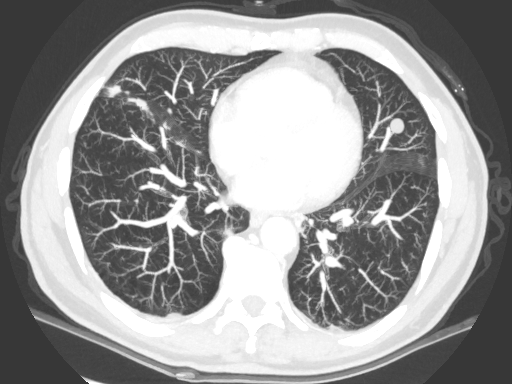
CT of the lungs, axial MIP over 11 mm, lung window settings.
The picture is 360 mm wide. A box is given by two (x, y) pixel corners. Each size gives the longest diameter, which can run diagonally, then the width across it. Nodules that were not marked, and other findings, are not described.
FINDINGS: There are two pulmonary nodules on this projection. (1) Nodule, 6 mm, in the right lower zone, anterior, within (113, 86)-(119, 93). (2) Solid nodule, 10 by 9 mm, in the left lower lung, anterior, within (391, 119)-(403, 132).
Conclusion: Multiple pulmonary nodules in both lungs, up to 10 mm here.